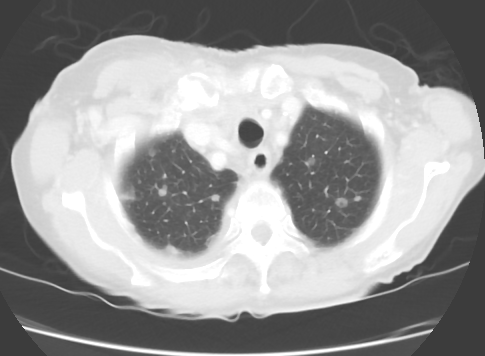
CT of the lungs, axial slice, lung window settings.
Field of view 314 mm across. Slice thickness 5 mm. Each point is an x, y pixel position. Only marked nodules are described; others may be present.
FINDINGS: There are eight pulmonary nodules on this slice. (1) Lung nodule, 3 mm, in the right upper lung, peripheral, at (140, 181). (2) 7 by 5 mm lung nodule in the right upper zone, anteriorly, close to the pleura, at (152, 153). (3) 8 by 5 mm lung nodule in the right upper lung, away from the chest wall, at (163, 191). (4) Lung nodule, 11 by 5 mm, in the right upper zone, posterior, against the costal pleura, at (170, 248). (5) 5 mm lung nodule in the upper zone of the right lung, at (216, 198). (6) Lung nodule, 6 mm, in the left upper zone, surrounded by aerated lung, at (311, 161). (7) 9 by 7 mm lung nodule in the upper zone of the left lung, at (341, 203). (8) 5 mm lung nodule in the left upper lung, subpleural, at (358, 199).
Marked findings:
Eight pulmonary nodules in both lungs, the largest 11 mm on this slice.